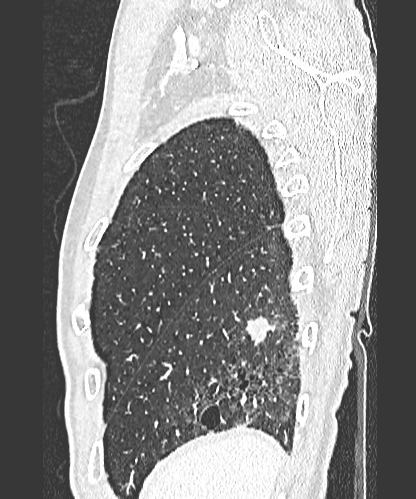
Chest CT, sagittal reformatted image, lung window (level -600, width 1500 HU).
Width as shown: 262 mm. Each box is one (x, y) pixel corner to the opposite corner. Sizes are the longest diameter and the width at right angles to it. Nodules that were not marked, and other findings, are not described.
On this image: A solid nodule is seen in the lower lobe; it measures about 1.8 x 1.8 cm on this plane. Position: (246, 317) to (274, 342).
Conclusion: Solid nodule in the lower lobe, 1.8 cm.